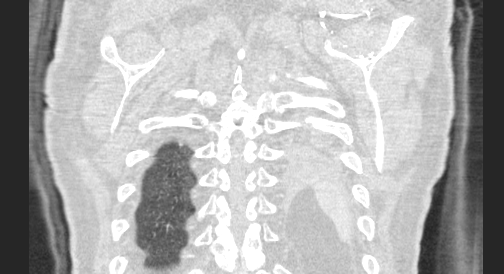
Thoracic CT, contrast-enhanced, coronal reconstruction, lung window (level -500, width 1500 HU).
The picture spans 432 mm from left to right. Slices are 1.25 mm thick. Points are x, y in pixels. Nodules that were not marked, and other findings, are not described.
There is a nodule in the lung, measuring about 5 mm. Location on the image: (180, 144).